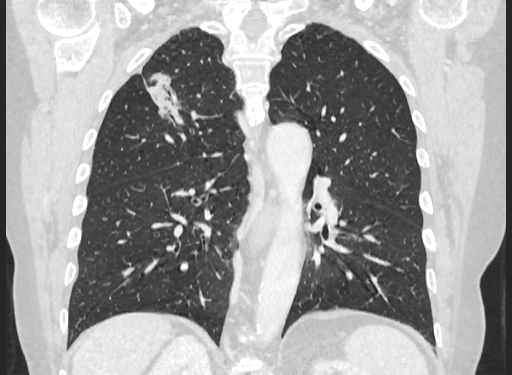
Chest CT, coronal reconstruction, lung window (level -500, width 1500 HU).
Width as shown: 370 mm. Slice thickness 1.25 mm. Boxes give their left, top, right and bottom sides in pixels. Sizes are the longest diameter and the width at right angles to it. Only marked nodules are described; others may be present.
FINDINGS: There is a solid lung mass in the right upper lung, measuring about 40 by 21 mm. Position: left=147, top=73, right=181, bottom=120.